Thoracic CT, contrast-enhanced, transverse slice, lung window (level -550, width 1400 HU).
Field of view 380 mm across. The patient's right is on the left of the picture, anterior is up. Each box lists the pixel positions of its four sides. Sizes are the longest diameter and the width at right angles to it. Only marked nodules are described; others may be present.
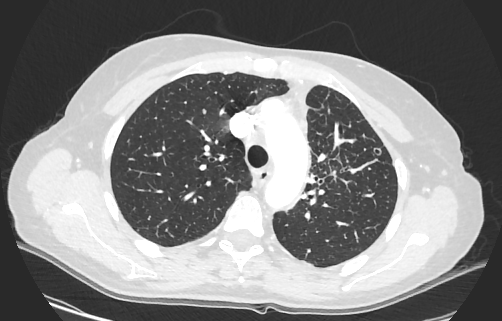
Description: A nodule is seen in the left upper lobe, subpleural; it measures about 7 mm on this slice. A small air space lies inside it, an air bronchogram or a cavity. Position: left=374, top=148, right=382, bottom=156.
Summary: Left upper lobe: nodule, mean diameter 7 mm.